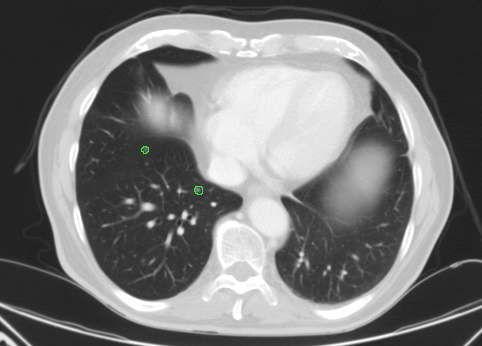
Chest CT, axial image, lung window.
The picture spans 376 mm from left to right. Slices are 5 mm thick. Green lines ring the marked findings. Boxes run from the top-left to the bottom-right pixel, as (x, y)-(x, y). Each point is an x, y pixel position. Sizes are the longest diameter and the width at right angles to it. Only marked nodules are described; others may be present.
Findings: There are two pulmonary nodules on this slice. (1) 4 mm nodule in the right lower zone, surrounded by aerated lung, at (144, 149). (2) 6 mm nodule in the right lower lung, within (195, 187)-(201, 193).
Conclusion: Two pulmonary nodules in the right lung, the largest 6 mm on this slice.